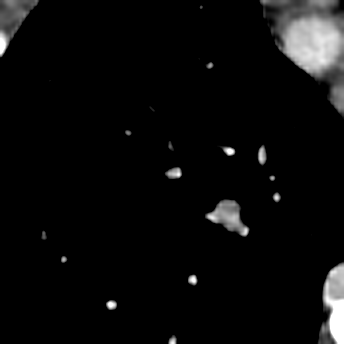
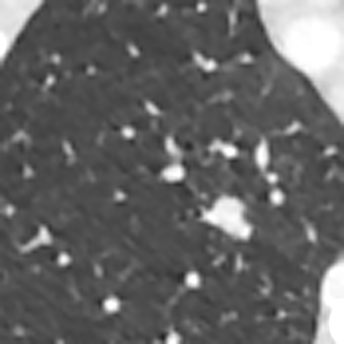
CT of the chest, magnified transverse slice, mediastinal window, then lung window.
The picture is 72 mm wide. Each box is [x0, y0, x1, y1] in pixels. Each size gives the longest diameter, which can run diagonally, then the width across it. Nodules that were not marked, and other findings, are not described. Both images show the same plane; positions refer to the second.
- Findings: This slice shows a solid nodule of about 0.7 x 0.5 cm in the lung, away from the chest wall.
- Appearance: It is dense throughout, with no ground-glass part.
- Position: Its bounding box is [217, 202, 240, 228].
- Impression: Solid nodule in the lung, 0.6 cm in average diameter.